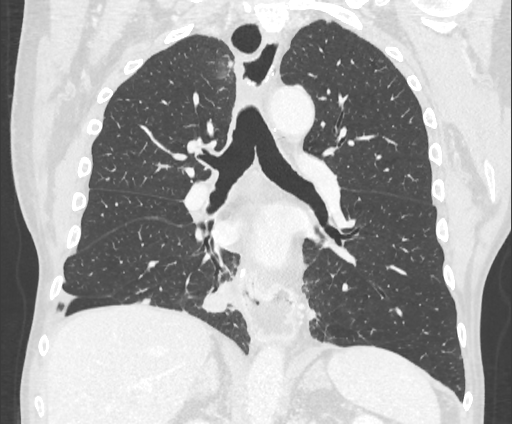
Chest CT, coronal reformatted image, lung window settings.
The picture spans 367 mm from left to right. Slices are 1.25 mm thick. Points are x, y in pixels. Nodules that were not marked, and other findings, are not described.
- Findings: A solid nodule is seen in the right lower zone; it measures about 27 x 20 mm on this plane.
- Position: (217, 300).